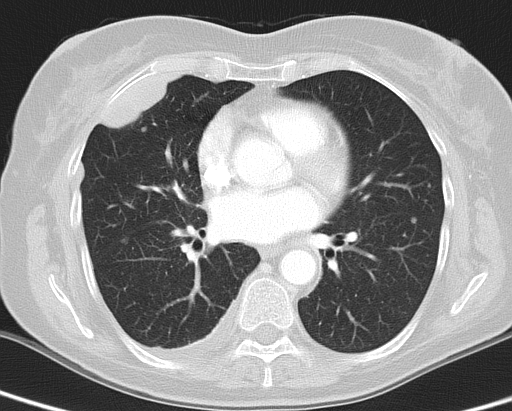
CT of the chest, transverse slice, lung window (level -450, width 1500 HU).
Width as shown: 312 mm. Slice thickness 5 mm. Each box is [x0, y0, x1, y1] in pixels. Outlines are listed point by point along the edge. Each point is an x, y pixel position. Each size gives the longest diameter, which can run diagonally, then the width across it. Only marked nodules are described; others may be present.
Findings: Three lesions are seen on this slice. (1) Solid lesion, 5.8 x 1.9 cm, in the right lung, anteriorly, abutting the pleura, outline 181,75 161,74 140,82 123,94 103,116 100,123 109,129 121,128 132,123 143,111 150,109 164,96 166,85 171,80 174,80. (2) 0.4 x 0.3 cm pulmonary nodule in the right lower lung, anteriorly, surrounded by aerated lung, at (144, 130). (3) Pulmonary nodule, 0.5 x 0.5 cm, in the left lung, within [409, 216, 417, 223].
Conclusion: Multiple pulmonary lesions in both lungs, up to 5.8 cm here.